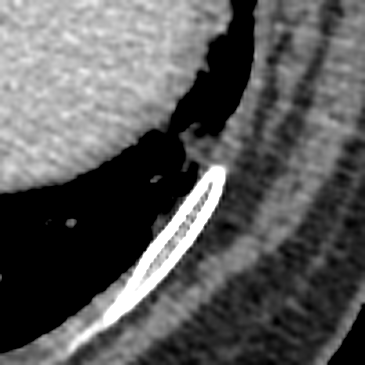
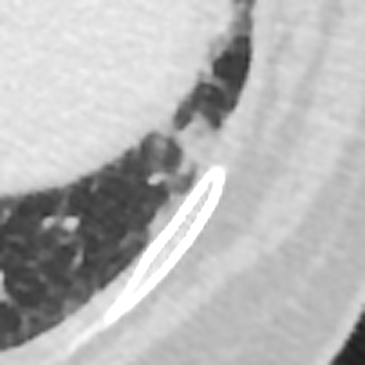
Chest CT, enlarged axial image, shown in a soft-tissue window and a lung window.
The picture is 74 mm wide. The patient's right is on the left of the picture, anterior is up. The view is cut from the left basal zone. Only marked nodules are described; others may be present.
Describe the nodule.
This slice shows an oval solid lung nodule of about 1.1 x 0.8 cm in the left basal lung.
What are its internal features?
It is of uniform soft-tissue density and hides the vessels within it.